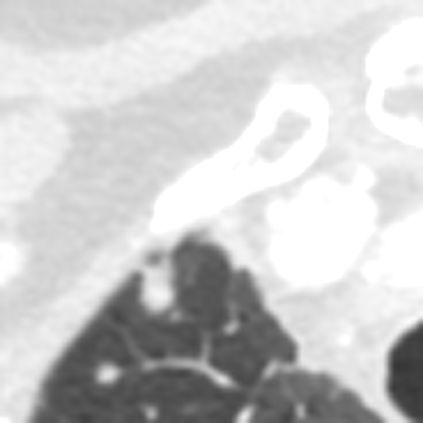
Thoracic CT, magnified axial slice, lung window.
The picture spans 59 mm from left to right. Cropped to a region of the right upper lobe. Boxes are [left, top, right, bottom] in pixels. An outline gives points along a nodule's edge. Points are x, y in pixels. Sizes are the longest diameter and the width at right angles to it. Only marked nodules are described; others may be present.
- Findings: There are two pulmonary nodules on this slice. (1) 0.4 x 0.3 cm nodule in the right lung, subpleural, within [98, 363, 123, 385]. (2) Solid nodule, 0.8 x 0.5 cm, in the right upper lobe, outline 166,262 157,263 147,279 147,308 154,316 172,311 178,300.
- Impression: Two pulmonary nodules, the largest 0.8 cm on this slice.